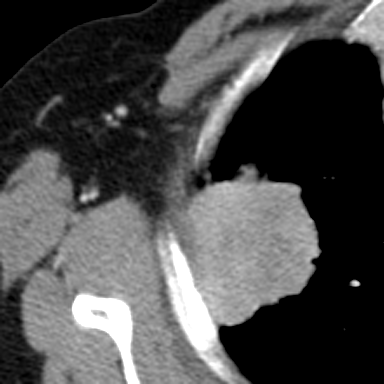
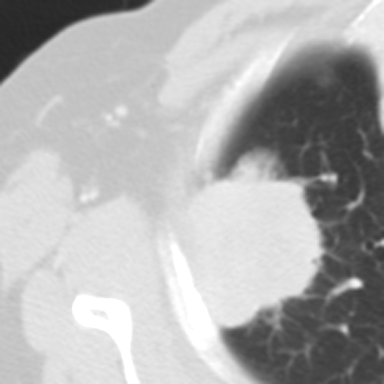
CT of the lungs, axial image, magnified, shown in a soft-tissue window and a lung window.
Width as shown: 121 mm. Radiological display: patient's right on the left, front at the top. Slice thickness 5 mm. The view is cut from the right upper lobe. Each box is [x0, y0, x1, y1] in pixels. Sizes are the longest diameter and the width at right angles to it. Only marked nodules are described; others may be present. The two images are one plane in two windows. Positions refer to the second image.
{"findings": "This slice shows a solid mass of about 5.2 x 4.6 cm in the right upper lobe, in contact with the chest wall pleura.", "appearance": "On the soft-tissue window it remains visible, about 80 HU.", "position": "Its bounding box is [179, 165, 322, 329].", "impression": "5.2 cm solid mass in the right upper lobe. A lung mass over 3 cm is treated as cancer until proven otherwise and usually needs PET/CT and tissue sampling."}